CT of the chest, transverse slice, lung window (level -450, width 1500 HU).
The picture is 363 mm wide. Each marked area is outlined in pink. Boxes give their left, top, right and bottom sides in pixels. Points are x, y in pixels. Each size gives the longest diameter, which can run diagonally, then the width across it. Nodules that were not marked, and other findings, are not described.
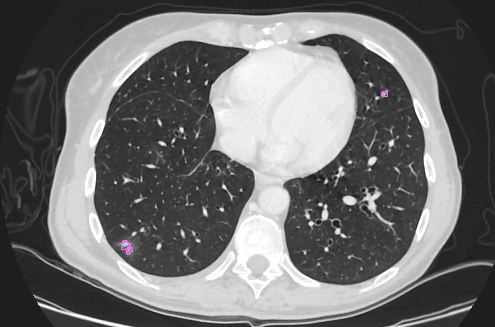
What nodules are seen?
There are three pulmonary nodules on this slice. (1) Solid nodule, 6 mm, in the right lower lobe, posteriorly, within left=122, top=241, right=129, bottom=248. (2) Solid nodule, 4 mm, in the right lower lobe, posteriorly, at (130, 249). (3) Nodule, 4 mm, in the lower zone of the left lung, anterior, away from the chest wall, at (384, 93).